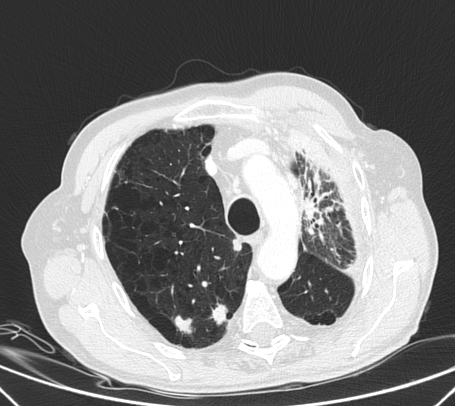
Chest CT, contrast-enhanced, axial image, lung window settings.
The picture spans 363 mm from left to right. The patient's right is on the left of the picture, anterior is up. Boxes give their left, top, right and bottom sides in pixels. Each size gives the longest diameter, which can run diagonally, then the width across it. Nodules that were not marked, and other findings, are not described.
- Findings: Three nodules are seen on this slice. (1) 1.8 x 1.4 cm solid nodule in the upper zone of the right lung, posteriorly, close to the pleura, within left=174, top=315, right=193, bottom=333. (2) 1.8 x 1.3 cm solid nodule, posteriorly, within left=212, top=303, right=228, bottom=325. (3) Solid nodule, 1.0 x 0.8 cm, within left=233, top=240, right=241, bottom=251.
- Impression: Three pulmonary nodules, the largest 1.8 cm on this slice.